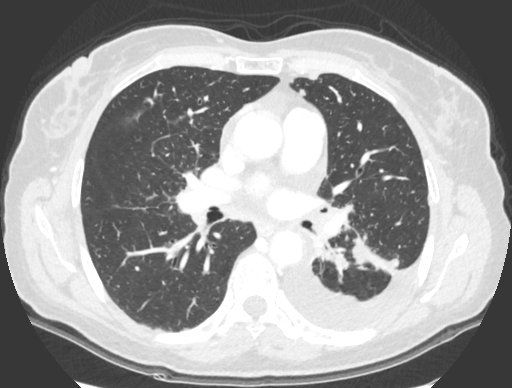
CT of the lungs, axial image, lung window.
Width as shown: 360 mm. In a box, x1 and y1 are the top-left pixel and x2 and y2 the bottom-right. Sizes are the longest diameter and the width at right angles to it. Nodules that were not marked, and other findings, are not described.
- Findings: There are two pulmonary nodules on this slice. (1) Nodule, 0.5 x 0.5 cm, in the left lung, anterior, within x1=300 y1=89 x2=306 y2=95. (2) 0.6 x 0.6 cm solid nodule in the left lung, posterior, within x1=389 y1=260 x2=397 y2=267.
- Impression: Multiple pulmonary nodules in the left lung, up to 0.6 cm here.